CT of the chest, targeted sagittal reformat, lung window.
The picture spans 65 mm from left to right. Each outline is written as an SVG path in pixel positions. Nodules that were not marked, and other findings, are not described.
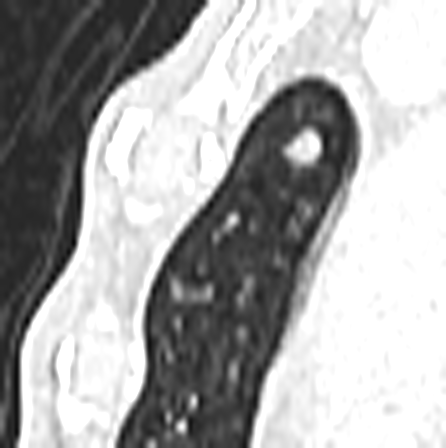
A solid nodule is seen in the lung; it measures about 0.5 x 0.4 cm on this plane. Outline: M318 130H309L294 149L299 162L322 157L325 144Z.